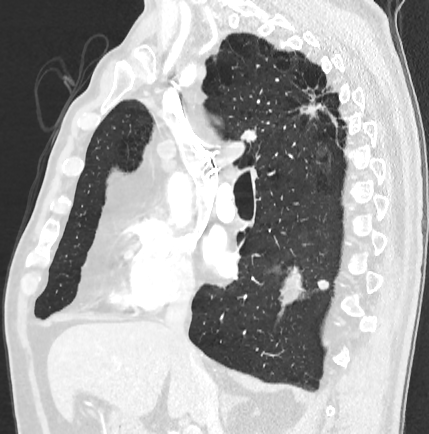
CT of the lungs, contrast-enhanced, sagittal reconstruction, lung window (level -550, width 1400 HU).
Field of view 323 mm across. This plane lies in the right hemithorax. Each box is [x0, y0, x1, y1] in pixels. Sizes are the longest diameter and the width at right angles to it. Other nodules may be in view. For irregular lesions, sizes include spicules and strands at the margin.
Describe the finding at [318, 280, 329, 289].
Rounded solid nodule in the right lower lobe, posterior, about 10 x 8 mm. It is dense throughout, with no ground-glass part.
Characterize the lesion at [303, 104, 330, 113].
Irregular nodule or cluster of touching nodules in the right upper lung, posteriorly, about 21 x 8 mm.
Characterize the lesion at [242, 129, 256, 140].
Solid nodule in the right upper lobe, about 12 x 10 mm.